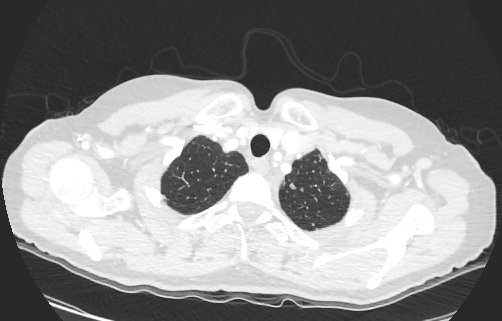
CT of the chest with intravenous contrast, transverse slice, lung window (level -550, width 1400 HU).
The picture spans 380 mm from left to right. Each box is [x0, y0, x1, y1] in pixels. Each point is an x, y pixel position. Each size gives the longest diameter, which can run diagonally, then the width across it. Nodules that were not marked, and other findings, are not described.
{"findings": "This slice shows three pulmonary nodules. (1) Lung nodule, 0.6 x 0.4 cm, in the left upper zone, within [290, 183, 296, 189]. (2) Lung nodule, 0.3 x 0.3 cm, in the left upper zone, surrounded by aerated lung, at (302, 189). (3) 0.3 x 0.2 cm lung nodule in the upper zone of the left lung, posterior, peripheral, at (313, 224).", "impression": "Multiple pulmonary nodules in the left lung, up to 0.6 cm here."}